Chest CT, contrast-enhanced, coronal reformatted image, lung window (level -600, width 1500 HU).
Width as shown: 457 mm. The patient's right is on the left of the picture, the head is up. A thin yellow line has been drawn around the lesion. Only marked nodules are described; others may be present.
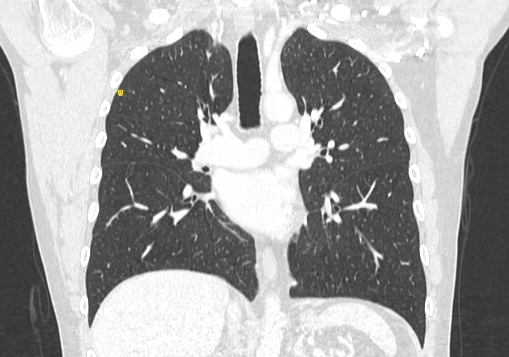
On this image: A nodule is seen in the right upper lobe; it measures about 0.3 x 0.3 cm on this plane.